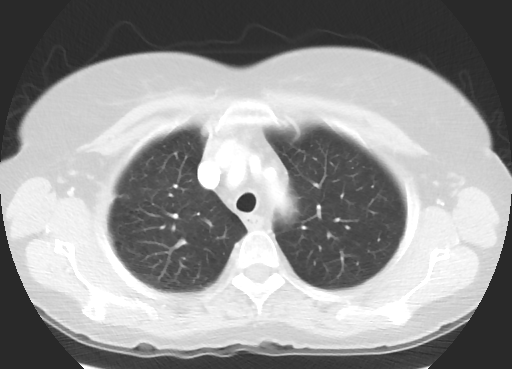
CT of the chest, four axial slices from top to bottom, lung window settings.
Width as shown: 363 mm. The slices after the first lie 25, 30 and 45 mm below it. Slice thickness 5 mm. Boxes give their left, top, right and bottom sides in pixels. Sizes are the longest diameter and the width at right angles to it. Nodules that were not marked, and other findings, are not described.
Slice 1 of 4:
No nodule is recorded at this level.
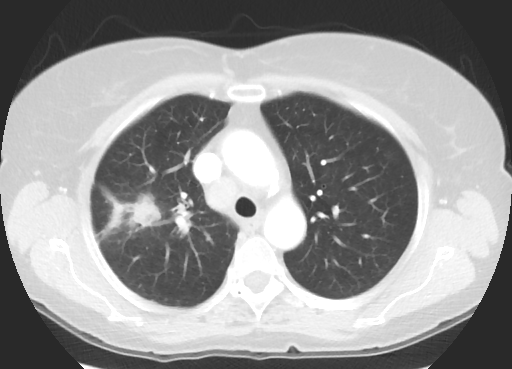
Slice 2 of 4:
There is a solid mass in the right upper lung, measuring about 1.9 x 1.7 cm. Position: left=133, top=200, right=158, bottom=225.
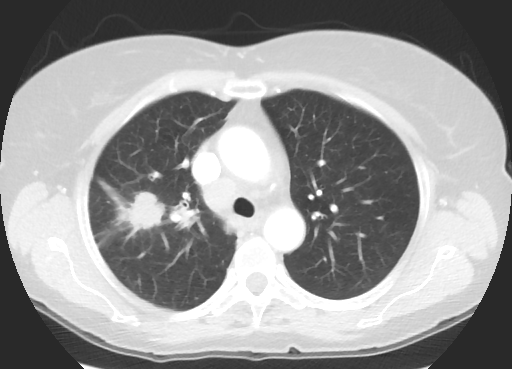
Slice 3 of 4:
About 2.9 x 2.4 cm here. It lies within left=128, top=193, right=162, bottom=231.
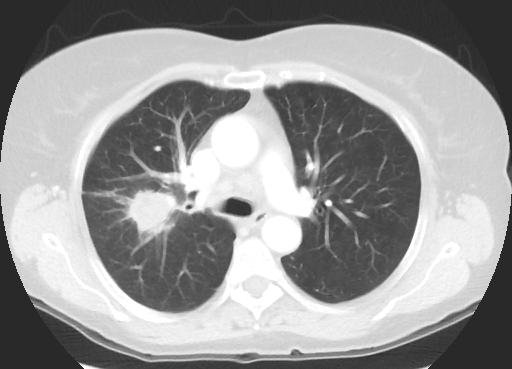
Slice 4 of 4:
At this level it is about 3.5 x 3.0 cm. It is dense throughout, with no ground-glass part. Location on the image: left=129, top=192, right=176, bottom=232.
Conclusion: Solid mass in the upper zone of the right lung, up to 3.5 cm on these images.